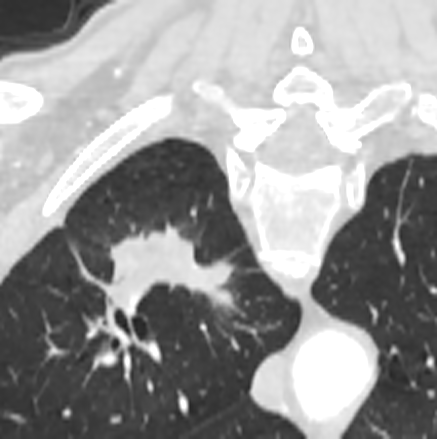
CT of the lungs, magnified coronal reconstruction, lung window.
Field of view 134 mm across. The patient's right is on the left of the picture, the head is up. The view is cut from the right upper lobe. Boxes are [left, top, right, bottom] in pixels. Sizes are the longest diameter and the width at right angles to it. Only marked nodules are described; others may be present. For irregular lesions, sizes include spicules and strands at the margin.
This plane shows an irregularly shaped solid mass of about 3.9 x 2.8 cm in the right upper lobe. It is of uniform soft-tissue density and hides the vessels within it. Position: [106, 224, 229, 308].